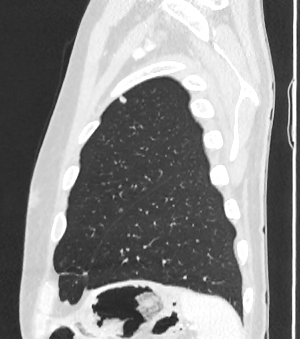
CT of the lungs, sagittal reformatted image, lung window.
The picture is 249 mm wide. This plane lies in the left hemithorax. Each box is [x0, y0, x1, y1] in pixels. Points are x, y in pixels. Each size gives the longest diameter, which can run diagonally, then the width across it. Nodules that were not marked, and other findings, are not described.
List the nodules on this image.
There are two pulmonary nodules on this plane. (1) Pulmonary nodule, 4 mm, in the left lower lung, at (120, 209). (2) 6 mm solid pulmonary nodule in the left upper lung, within [120, 96, 126, 103].